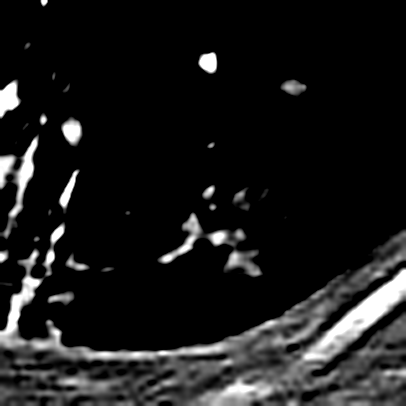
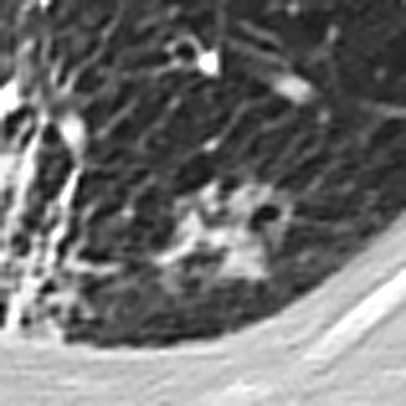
Chest CT, targeted axial image, shown in a soft-tissue window and a lung window.
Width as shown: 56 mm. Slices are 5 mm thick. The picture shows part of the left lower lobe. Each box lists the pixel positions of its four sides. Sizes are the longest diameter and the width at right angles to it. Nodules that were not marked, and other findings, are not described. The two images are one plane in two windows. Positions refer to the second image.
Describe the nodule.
This slice shows a nodule of about 9 x 7 mm in the left lower lobe, peripheral.
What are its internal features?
Distance to the pleura is about 6 mm.
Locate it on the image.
It lies within left=221, top=221, right=261, bottom=282.